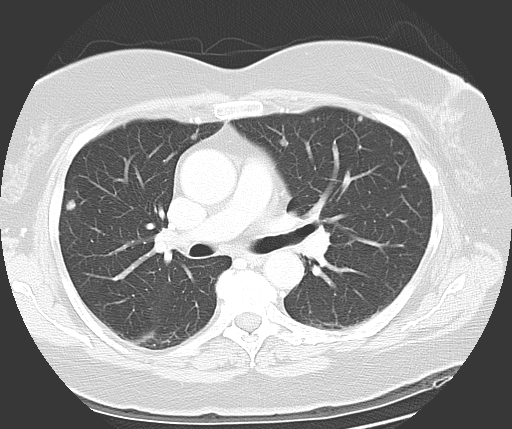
CT of the chest with intravenous contrast, axial slice, lung window.
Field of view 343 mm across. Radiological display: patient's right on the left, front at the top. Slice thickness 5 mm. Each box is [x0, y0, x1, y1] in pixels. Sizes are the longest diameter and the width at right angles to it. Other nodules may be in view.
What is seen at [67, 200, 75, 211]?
Oval nodule in the mid zone of the right lung, peripheral, about 0.9 x 0.6 cm.
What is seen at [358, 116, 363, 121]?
Nodule in the left mid lung, anteriorly, in contact with the chest wall pleura, about 0.5 x 0.4 cm.
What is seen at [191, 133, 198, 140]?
Nodule in the right mid lung, anterior, close to the pleura, about 0.6 x 0.4 cm.